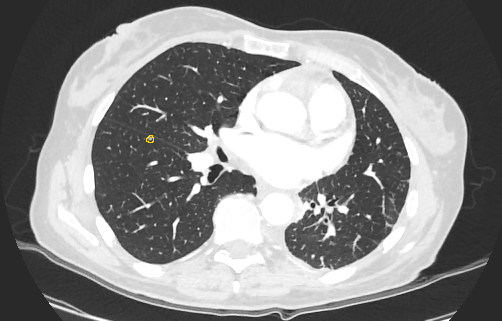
Thoracic CT, axial slice, lung window (level -550, width 1400 HU).
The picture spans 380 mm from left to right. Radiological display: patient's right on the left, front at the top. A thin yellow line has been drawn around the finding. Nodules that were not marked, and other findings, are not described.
- Findings: There is a pulmonary nodule in the right mid zone, surrounded by aerated lung, measuring about 5 mm.
- Impression: Pulmonary nodule in the right mid zone, mean diameter 4 mm.